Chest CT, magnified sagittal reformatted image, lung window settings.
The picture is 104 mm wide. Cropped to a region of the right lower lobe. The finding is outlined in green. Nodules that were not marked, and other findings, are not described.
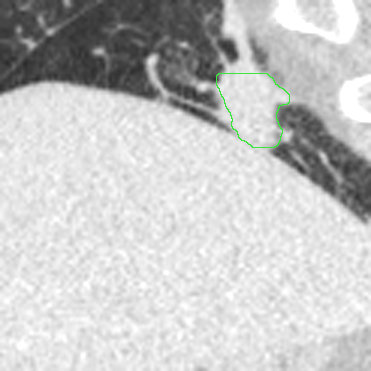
A solid lung nodule is seen in the right lower lobe; it measures about 2.5 x 1.8 cm on this plane.